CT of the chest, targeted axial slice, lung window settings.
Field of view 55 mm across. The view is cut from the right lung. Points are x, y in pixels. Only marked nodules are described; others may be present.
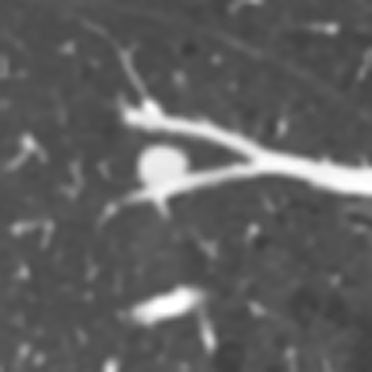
This slice shows an oval solid pulmonary nodule of about 7 x 5 mm in the right lung, away from the chest wall. It is dense throughout, with no ground-glass part. Location on the image: (161, 167).